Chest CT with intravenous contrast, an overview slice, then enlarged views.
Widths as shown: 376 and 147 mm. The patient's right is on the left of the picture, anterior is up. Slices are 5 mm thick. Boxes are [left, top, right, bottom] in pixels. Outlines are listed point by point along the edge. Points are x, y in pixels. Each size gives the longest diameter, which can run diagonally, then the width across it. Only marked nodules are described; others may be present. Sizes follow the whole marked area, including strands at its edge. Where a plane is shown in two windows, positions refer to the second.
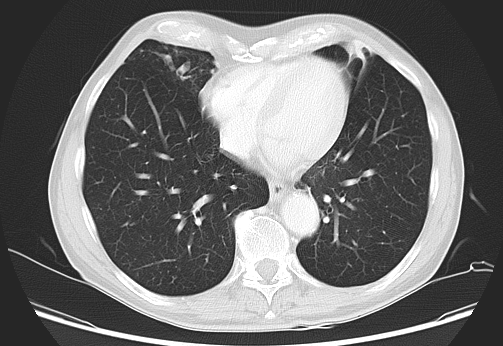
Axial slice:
This slice shows at least six nodules. (1) Lung nodule, 3 mm, in the right lower lung, anterior, close to the pleura, at (141, 51). (2) Lesion, 16 x 8 mm, in the right lung, anterior, peripheral, outline 160,54 167,63 167,65 169,66 171,71 173,71 175,64 172,56. (3) Irregular nodule or cluster of touching nodules, 17 x 13 mm, in the right lung, anterior, subpleural, outline 190,61 187,61 181,66 177,67 177,73 181,81 192,76 193,74 191,75 183,74 190,65. (4) Lung nodule, 5 x 3 mm, in the right lower zone, anteriorly, within [198, 69, 205, 72]. (5) 5 mm lung nodule in the right lower zone, anterior, at (212, 70). (6) 25 x 17 mm cluster of touching nodules or irregular nodule in the left lung, anterior, against the costal pleura, outline 341,45 347,52 347,63 358,57 362,62 361,67 363,67 365,63 365,58 361,49 367,47 371,54 373,52 369,48 358,44.
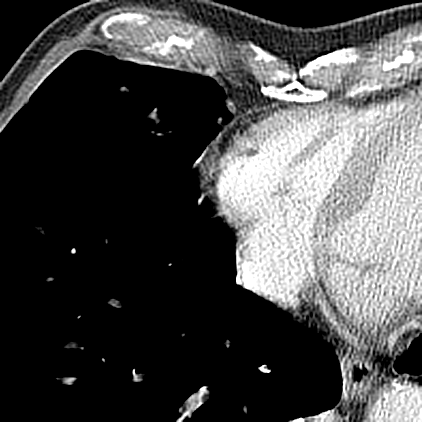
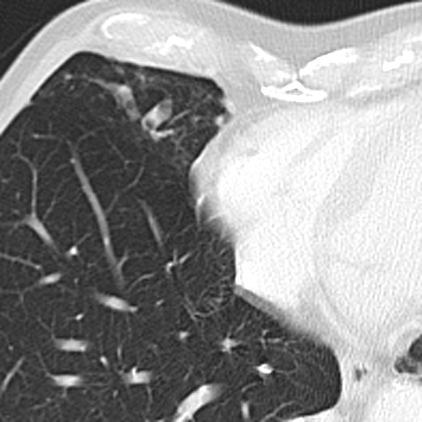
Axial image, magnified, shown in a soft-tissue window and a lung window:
At least five nodules are seen on this slice. (1) Lung nodule, 3 mm, in the right lung, subpleural, within [64, 75, 71, 80]. (2) Lesion, 16 x 8 mm, in the right lung, peripheral, outline 108,84 131,121 137,120 140,105 134,89. (3) Irregular nodule or cluster of touching nodules, 17 x 13 mm, in the right lung, close to the pleura, outline 172,99 165,99 153,109 144,112 144,125 152,142 155,143 177,131 178,127 158,127 172,108. (4) 5 x 3 mm lung nodule in the right lung, within [189, 116, 204, 123]. (5) 5 mm lung nodule in the right lung, within [214, 114, 224, 125].
Conclusion: Multiple pulmonary nodules in both lungs.